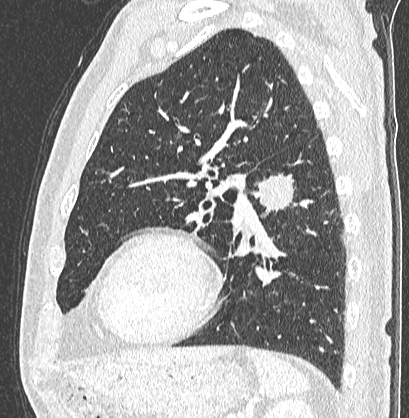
Chest CT, sagittal reformatted image, lung window.
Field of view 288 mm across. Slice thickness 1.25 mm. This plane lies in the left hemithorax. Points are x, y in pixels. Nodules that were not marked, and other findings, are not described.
Description: There is a solid nodule in the mid zone of the left lung, posterior, measuring about 2.6 x 2.5 cm. Position: (276, 192).
IMPRESSION: Mid zone of the left lung: solid nodule, 2.6 cm.